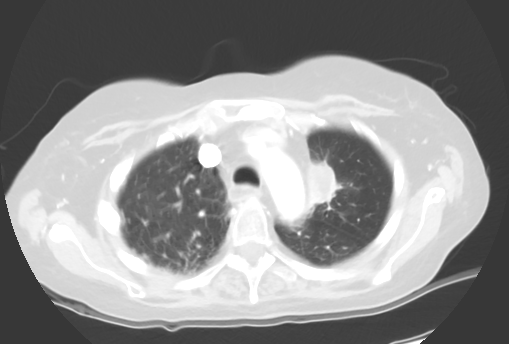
CT of the lungs, transverse slice, lung window.
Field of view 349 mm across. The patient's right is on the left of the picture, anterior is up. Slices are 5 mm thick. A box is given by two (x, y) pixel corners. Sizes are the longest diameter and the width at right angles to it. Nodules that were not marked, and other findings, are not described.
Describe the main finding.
Solid mass in the left lung, about 33 by 23 mm.
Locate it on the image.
Location on the image: (308, 164)-(337, 208).